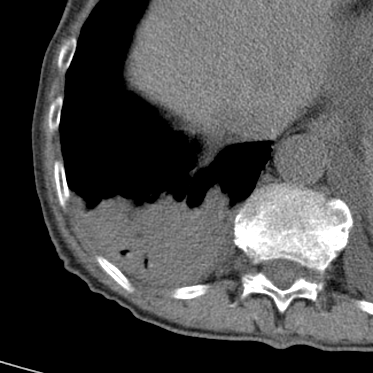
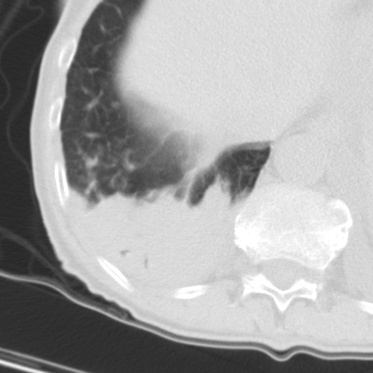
CT of the chest, targeted transverse slice, mediastinal window, then lung window.
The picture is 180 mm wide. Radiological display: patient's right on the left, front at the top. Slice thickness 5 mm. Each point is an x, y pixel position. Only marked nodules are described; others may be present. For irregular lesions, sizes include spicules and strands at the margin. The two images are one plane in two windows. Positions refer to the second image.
- Findings: This slice shows at least two lesions. (1) Nodule, 7 by 5 mm, subpleural, at (92, 161). (2) Group of merging nodules or irregular mass, 92 by 62 mm, at (163, 237).